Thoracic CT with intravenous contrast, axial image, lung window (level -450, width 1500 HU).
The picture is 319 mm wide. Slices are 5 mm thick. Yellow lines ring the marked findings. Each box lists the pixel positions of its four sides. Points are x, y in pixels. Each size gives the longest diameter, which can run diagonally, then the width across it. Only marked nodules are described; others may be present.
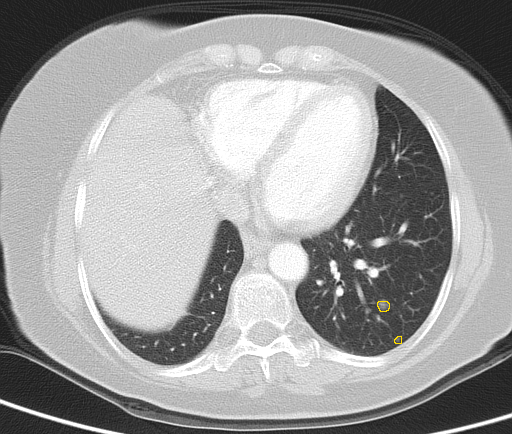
Findings: There are two pulmonary nodules on this slice. (1) Pulmonary nodule, 0.7 x 0.6 cm, in the left lower lung, posteriorly, within left=378, top=302, right=388, bottom=310. (2) Pulmonary nodule, 0.4 x 0.3 cm, in the left lower zone, posterior, abutting the pleura, at (398, 340).
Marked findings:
Two pulmonary nodules in the left lung, the largest 0.7 cm on this slice.